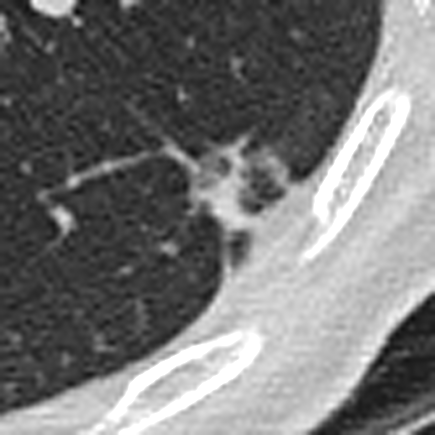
CT of the lungs, targeted transverse slice, lung window (level -450, width 1500 HU).
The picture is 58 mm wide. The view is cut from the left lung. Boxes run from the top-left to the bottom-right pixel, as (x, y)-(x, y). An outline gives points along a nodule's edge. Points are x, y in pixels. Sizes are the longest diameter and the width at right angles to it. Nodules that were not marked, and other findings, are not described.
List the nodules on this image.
At least two nodules are seen on this slice. (1) 1.2 x 0.8 cm cluster of touching nodules or irregular nodule in the left lung, in contact with the chest wall pleura, outline (238, 154) (223, 177) (200, 190) (199, 205) (232, 239) (247, 240) (261, 218) (246, 207) (251, 169). (2) 0.5 x 0.3 cm solid lung nodule in the left lung, against the costal pleura, within (264, 157)-(292, 191).